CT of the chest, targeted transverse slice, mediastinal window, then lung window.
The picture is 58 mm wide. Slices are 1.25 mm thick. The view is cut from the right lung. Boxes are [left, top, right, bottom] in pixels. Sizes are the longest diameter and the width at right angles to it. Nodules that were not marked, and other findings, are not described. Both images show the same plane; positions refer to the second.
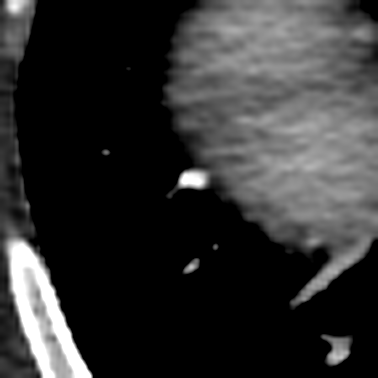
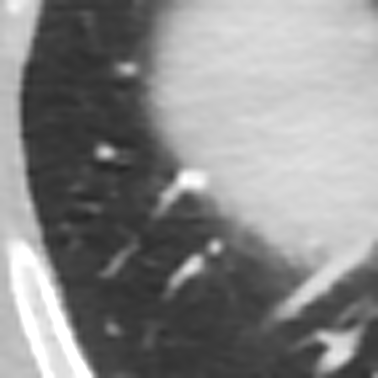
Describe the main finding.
A pulmonary nodule is seen in the right lung; it measures about 5 mm on this slice.
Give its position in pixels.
It lies within [178, 170, 212, 191].